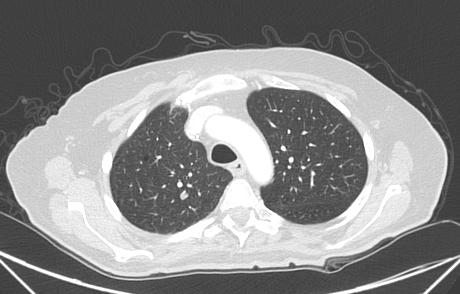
CT of the chest with intravenous contrast, series of six axial images, cranial to caudal, lung window settings.
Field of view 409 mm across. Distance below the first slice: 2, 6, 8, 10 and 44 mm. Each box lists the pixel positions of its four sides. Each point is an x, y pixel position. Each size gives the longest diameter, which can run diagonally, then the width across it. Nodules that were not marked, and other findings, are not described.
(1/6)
This slice shows a solid nodule of about 6 mm in the upper zone of the right lung. It lies within left=181, top=194, right=187, bottom=200.
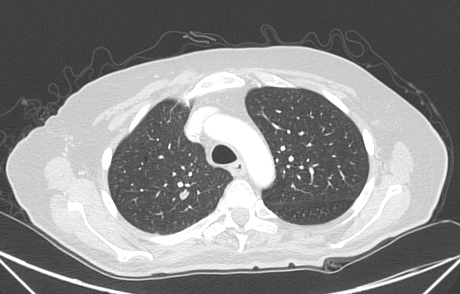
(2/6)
There is a solid nodule in the upper zone of the right lung, away from the chest wall, measuring about 8 by 6 mm. It is dense throughout, with no ground-glass part. Its bounding box is left=180, top=192, right=187, bottom=200.
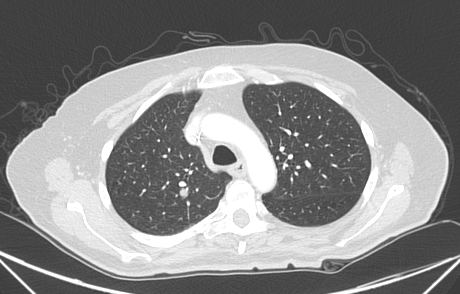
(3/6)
A solid nodule is seen in the right upper lung; it measures about 6 mm on this slice. It lies within left=181, top=190, right=187, bottom=195.
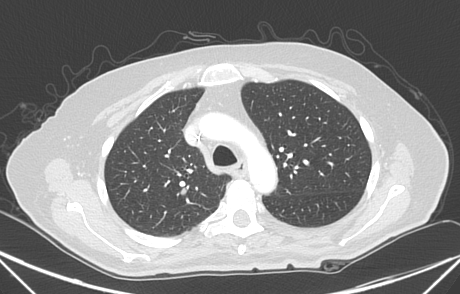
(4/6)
A solid nodule is seen in the right upper zone; it measures about 7 mm on this slice. Location on the image: left=181, top=188, right=187, bottom=195.
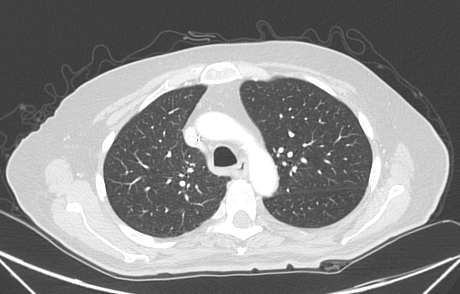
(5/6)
This slice shows a solid nodule of about 4 mm in the upper zone of the right lung. It lies at (183, 191).
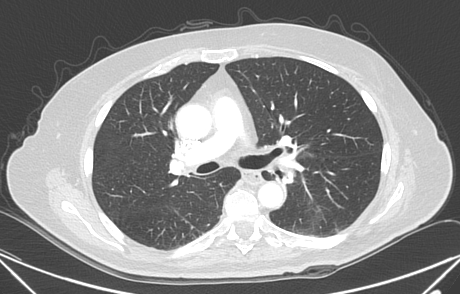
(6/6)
Nodule in the right mid zone, about 3 mm. It is larger on the slices below. Position: (208, 183).
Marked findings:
These slices show multiple nodules in the right lung.